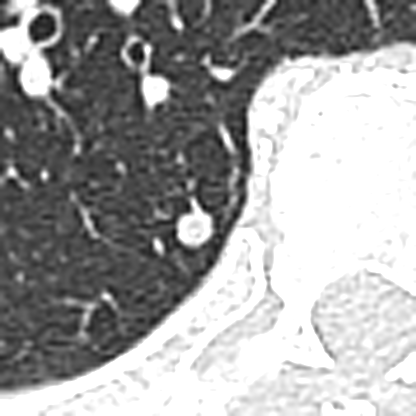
Chest CT, targeted axial image, lung window.
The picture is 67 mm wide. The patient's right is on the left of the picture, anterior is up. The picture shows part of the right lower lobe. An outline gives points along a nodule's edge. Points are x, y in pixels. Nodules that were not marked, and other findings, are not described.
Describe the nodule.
There is a solid nodule in the right lower lobe, measuring about 6 mm.
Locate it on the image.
Its outline runs through 178,231 186,247 214,239 214,223 206,215 188,216.